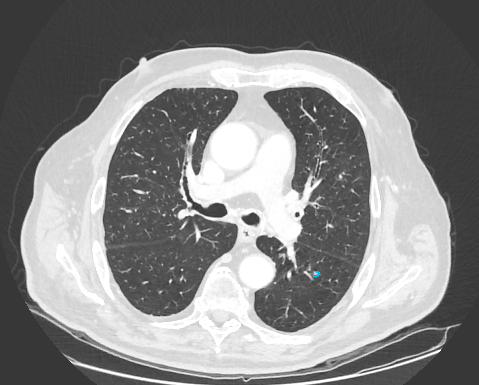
CT of the chest, contrast-enhanced, axial image, lung window.
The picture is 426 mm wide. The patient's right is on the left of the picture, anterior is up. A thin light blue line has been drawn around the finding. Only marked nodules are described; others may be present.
Description: A nodule is seen in the left mid zone, posteriorly, away from the chest wall; it measures about 0.4 x 0.3 cm on this slice.
IMPRESSION: Nodule in the left mid zone, mean diameter 0.4 cm.